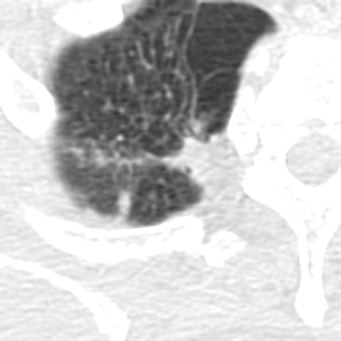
CT of the lungs, series of four magnified axial images, cranial to caudal, lung window.
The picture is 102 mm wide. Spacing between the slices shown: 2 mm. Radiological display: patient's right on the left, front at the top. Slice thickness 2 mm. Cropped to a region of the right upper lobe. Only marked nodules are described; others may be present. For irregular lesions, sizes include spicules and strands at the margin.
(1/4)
There is a solid nodule in the right upper lobe, measuring about 20 by 19 mm.
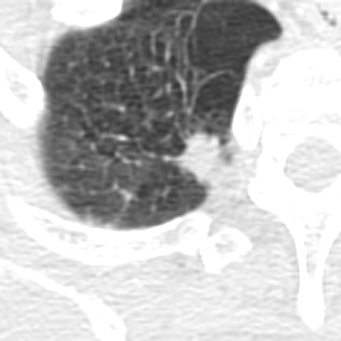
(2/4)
Solid nodule in the right upper lobe, about 17 by 14 mm.
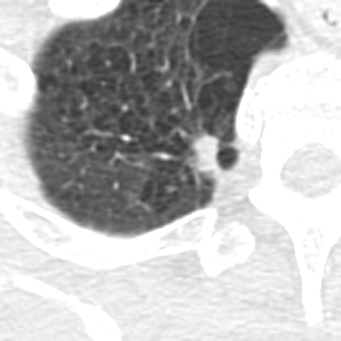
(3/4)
Solid nodule in the right upper lobe, about 15 by 11 mm.
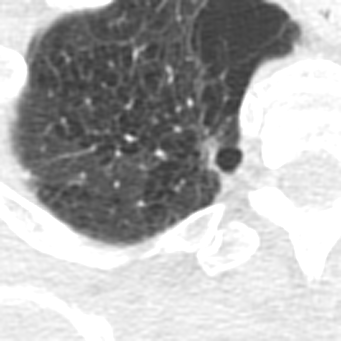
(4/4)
This slice shows a solid nodule of about 11 by 7 mm in the right upper lobe.
Impression: Solid nodule in the right upper lobe, up to 20 mm on these images.